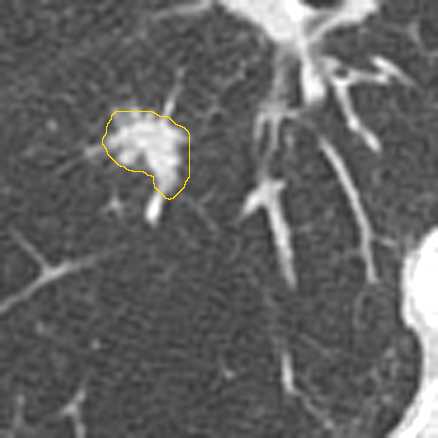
Chest CT, enlarged axial image, lung window settings.
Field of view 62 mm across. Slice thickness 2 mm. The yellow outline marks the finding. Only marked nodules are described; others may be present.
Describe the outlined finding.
A solid nodule is seen in the lung, away from the chest wall; it measures about 14 x 11 mm on this slice.